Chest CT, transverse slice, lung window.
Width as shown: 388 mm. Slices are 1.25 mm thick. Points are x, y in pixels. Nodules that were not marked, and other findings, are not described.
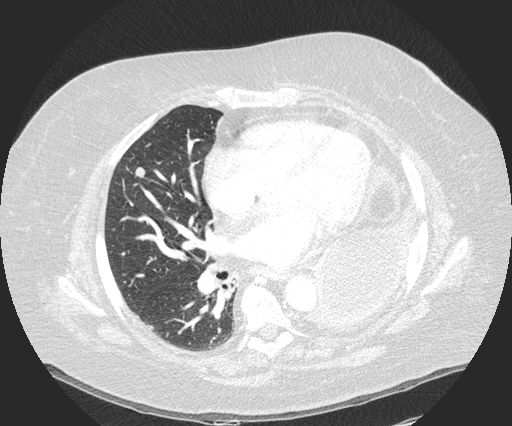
- Findings: Solid nodule in the right lung, anterior, about 8 mm.
- Position: It lies at (140, 172).